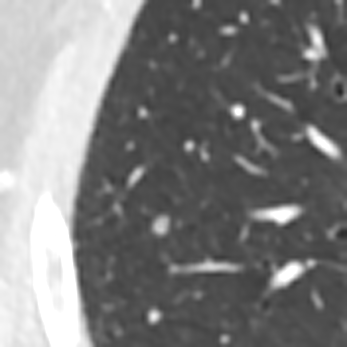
Thoracic CT, enlarged axial image, lung window settings.
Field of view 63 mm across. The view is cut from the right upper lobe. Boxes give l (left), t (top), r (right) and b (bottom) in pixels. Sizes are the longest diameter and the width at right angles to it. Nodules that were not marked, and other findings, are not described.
{"findings": "A nodule is seen in the right upper lobe; it measures about 4 mm on this slice.", "position": "l=154, t=217, r=172, b=236."}